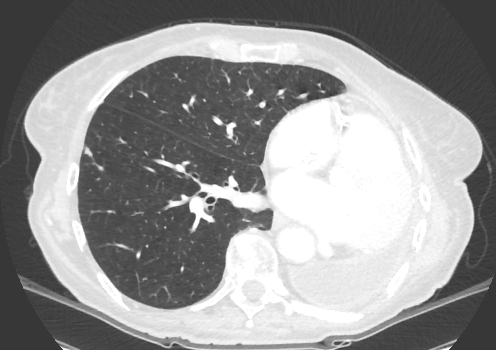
CT of the chest, transverse slice, lung window.
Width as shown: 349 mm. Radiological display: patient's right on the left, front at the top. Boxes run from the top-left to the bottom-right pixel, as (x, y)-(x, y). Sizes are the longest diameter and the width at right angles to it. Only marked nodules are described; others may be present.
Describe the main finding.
Solid nodule in the right lung, about 6 x 4 mm.
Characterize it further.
It is dense throughout, with no ground-glass part.
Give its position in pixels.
Its bounding box is (85, 148)-(92, 156).